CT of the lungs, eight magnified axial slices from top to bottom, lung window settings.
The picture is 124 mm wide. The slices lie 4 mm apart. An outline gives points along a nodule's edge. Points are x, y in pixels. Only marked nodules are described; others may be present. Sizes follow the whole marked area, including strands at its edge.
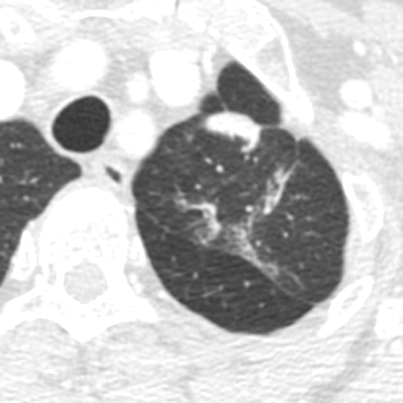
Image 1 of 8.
There is a solid mass in the lung, measuring about 1.6 x 0.8 cm. This slice passes near its upper edge. Its outline runs through 209,118 211,129 237,133 248,139 250,146 256,141 258,126 242,116 219,114.
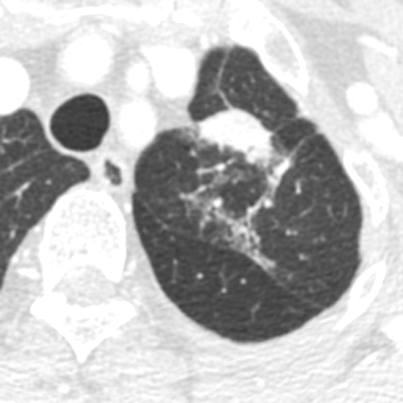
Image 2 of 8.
About 2.4 x 1.3 cm here. It is larger on the slices below. Its outline runs through 199,124 202,137 217,141 221,146 225,143 247,153 248,160 268,156 270,134 244,112 231,110.
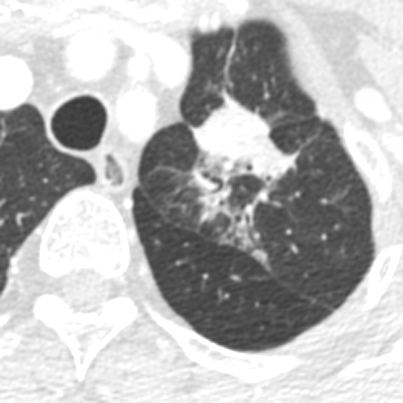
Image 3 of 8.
At this level it is about 3.2 x 2.2 cm. Outline: 194,130 209,160 228,158 223,163 225,170 237,158 249,159 256,174 275,176 294,157 283,157 267,139 266,124 225,95 226,106.
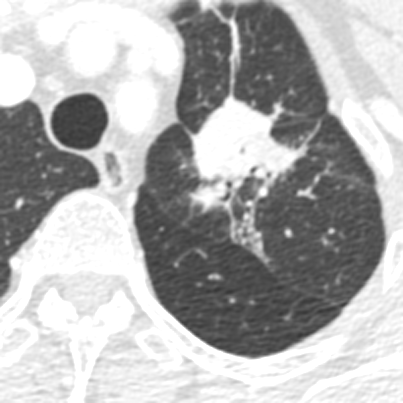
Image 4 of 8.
The mass measures about 3.4 x 2.6 cm here. Its outline runs through 193,136 195,158 207,178 244,176 254,164 262,165 258,176 271,170 273,177 301,150 275,144 268,135 270,120 231,97.
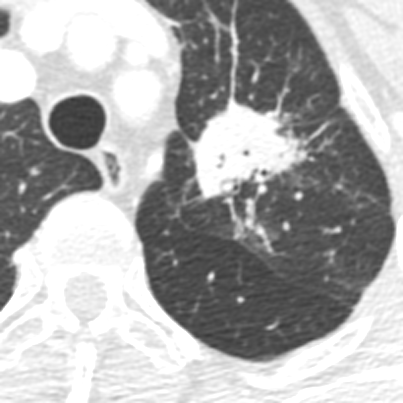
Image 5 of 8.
The mass measures about 3.5 x 2.7 cm here. It is of uniform soft-tissue density and hides the vessels within it. Outline: 278,111 260,116 230,99 193,144 204,195 228,190 223,180 246,178 252,168 287,167 296,141 274,133.
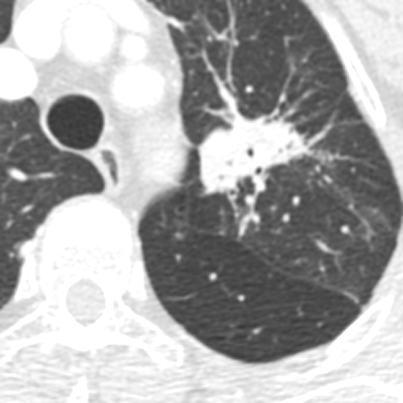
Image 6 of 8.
About 3.3 x 2.2 cm here. Its outline runs through 301,139 288,132 289,124 264,124 262,118 249,122 235,114 228,132 218,130 201,146 207,190 232,188 238,176 252,174 256,166 302,152.
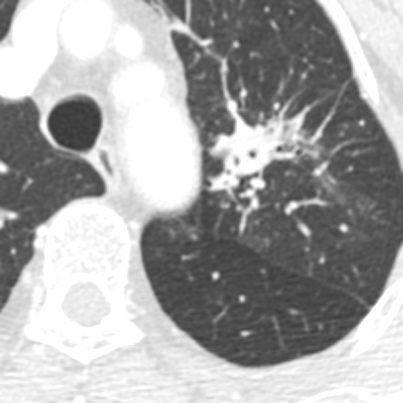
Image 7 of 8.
It measures about 2.9 x 1.8 cm on this slice. It is larger on the slices above. Outline: 282,123 253,130 236,115 236,132 221,136 214,149 229,151 231,172 212,186 228,188 237,183 237,174 260,170 281,142.
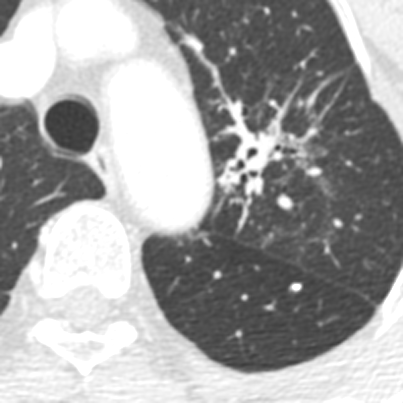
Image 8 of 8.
It measures about 1.4 x 1.3 cm on this slice. This slice passes near its lower edge. Outline: 237,132 243,139 237,158 244,158 245,150 255,146 258,152 246,162 245,170 260,170 276,138 260,134 256,141 246,130.
IMPRESSION: Solid mass in the lung. It has a volume of about 10 mL and a craniocaudal extent of 31 mm. A lung mass over 3 cm is treated as cancer until proven otherwise and usually needs PET/CT and tissue sampling.